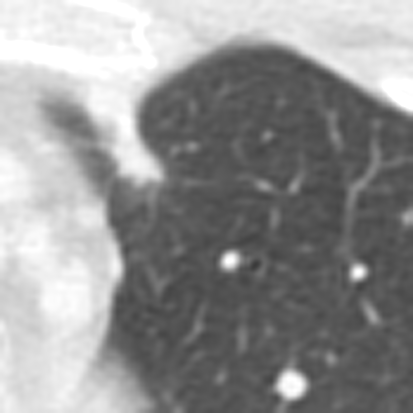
CT of the chest, axial slice, magnified, lung window (level -600, width 1600 HU).
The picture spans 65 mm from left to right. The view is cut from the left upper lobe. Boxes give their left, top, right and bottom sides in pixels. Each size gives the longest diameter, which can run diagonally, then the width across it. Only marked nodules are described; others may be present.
{"findings": "A lesion is seen in the left upper lobe; it measures about 12 x 6 mm on this slice.", "position": "Its bounding box is left=109, top=123, right=165, bottom=184."}